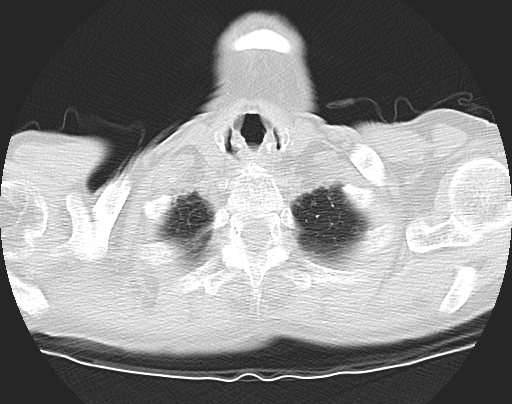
Thoracic CT, four axial slices from top to bottom, lung window settings.
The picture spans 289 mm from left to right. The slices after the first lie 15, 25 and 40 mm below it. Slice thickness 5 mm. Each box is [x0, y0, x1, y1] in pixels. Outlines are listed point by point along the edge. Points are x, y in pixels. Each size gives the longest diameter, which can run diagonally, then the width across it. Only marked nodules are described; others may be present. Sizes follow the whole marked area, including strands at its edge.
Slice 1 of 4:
No nodule is recorded at this level.
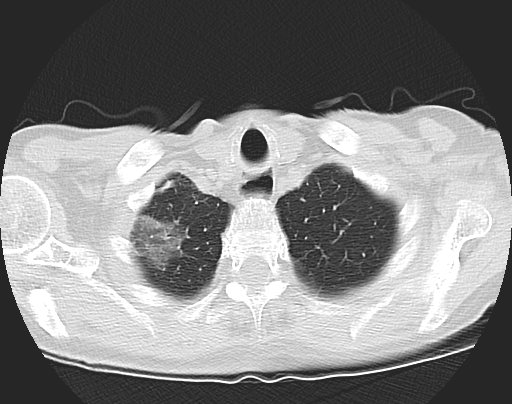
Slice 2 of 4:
This slice shows a mass of about 34 by 33 mm in the right upper lobe. Its bounding box is [131, 215, 187, 271].
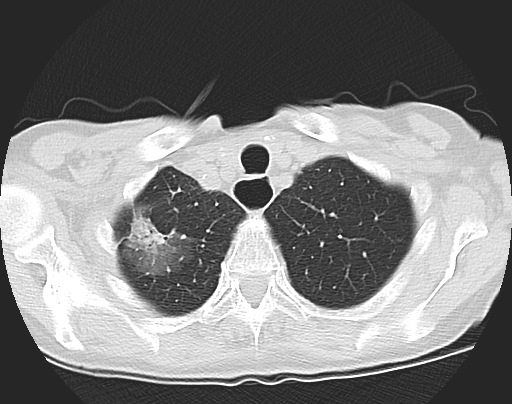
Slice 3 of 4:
This slice shows a lobulated or irregular mass of about 44 by 36 mm in the right upper lobe. Position: [124, 204, 196, 276].
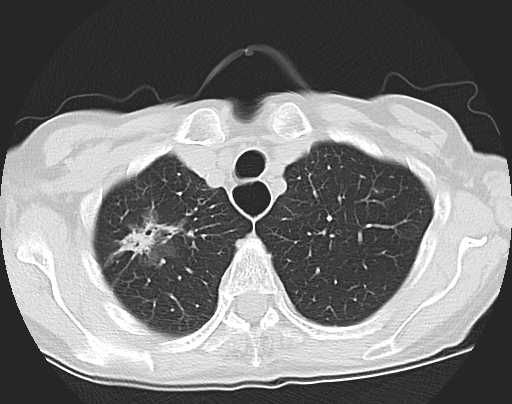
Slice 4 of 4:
There is a mass in the right upper lobe, measuring about 48 by 23 mm. Its outline runs through 186,218 161,224 154,210 146,210 141,224 129,224 131,233 115,241 118,247 111,257 130,250 134,252 131,259 147,254 158,242 167,241.
Impression: Mass in the right upper lobe, up to 48 mm on these images.